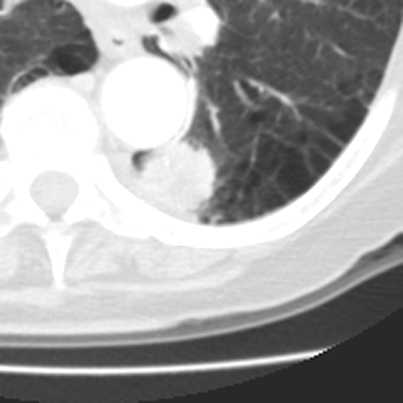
CT of the chest, four magnified axial slices from top to bottom, lung window.
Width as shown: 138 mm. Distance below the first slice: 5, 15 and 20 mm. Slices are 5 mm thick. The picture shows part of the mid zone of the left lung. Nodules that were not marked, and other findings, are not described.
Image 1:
This slice shows a round solid pulmonary nodule of about 25 by 22 mm in the mid zone of the left lung.
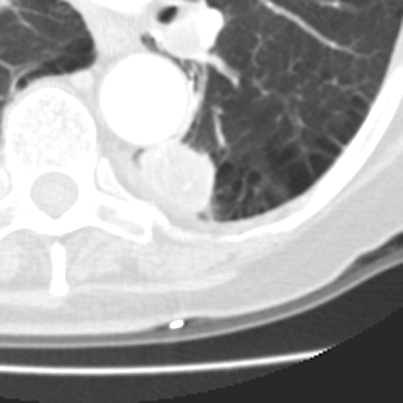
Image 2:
At this level it is about 28 by 19 mm. It is dense throughout, with no ground-glass part.
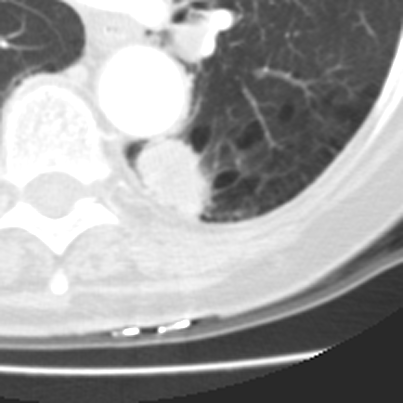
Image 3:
About 29 by 20 mm here.
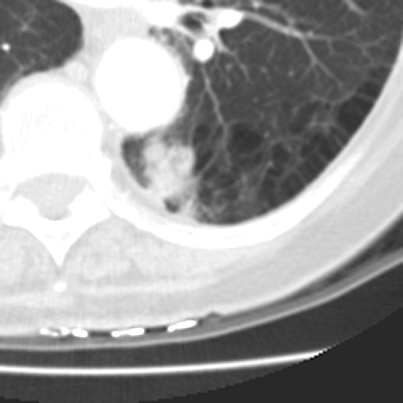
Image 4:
The pulmonary nodule measures about 22 by 18 mm here.
Conclusion: Solid pulmonary nodule in the mid zone of the left lung, up to 29 mm on these images.